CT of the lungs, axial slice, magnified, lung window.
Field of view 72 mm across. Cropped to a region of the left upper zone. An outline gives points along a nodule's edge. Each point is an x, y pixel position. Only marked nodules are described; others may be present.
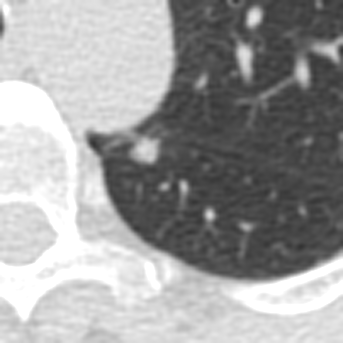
- Findings: A solid pulmonary nodule is seen in the upper zone of the left lung; it measures about 7 mm on this slice.
- Position: Its edge follows (149, 139) (136, 147) (133, 158) (154, 165) (161, 144).